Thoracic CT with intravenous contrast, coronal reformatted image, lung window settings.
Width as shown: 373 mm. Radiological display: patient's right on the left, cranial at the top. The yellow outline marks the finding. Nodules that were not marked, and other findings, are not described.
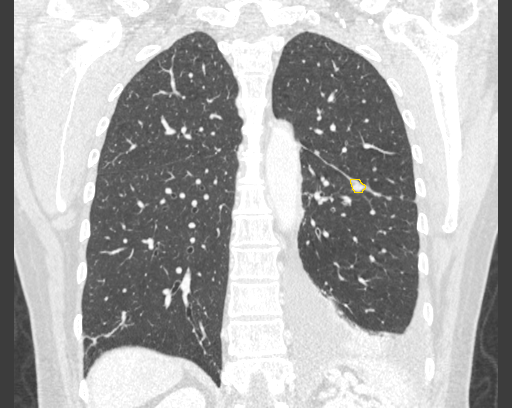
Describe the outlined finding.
A solid lung nodule is seen in the left mid zone; it measures about 1.1 x 0.8 cm on this plane.
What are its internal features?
It is of uniform soft-tissue density and hides the vessels within it.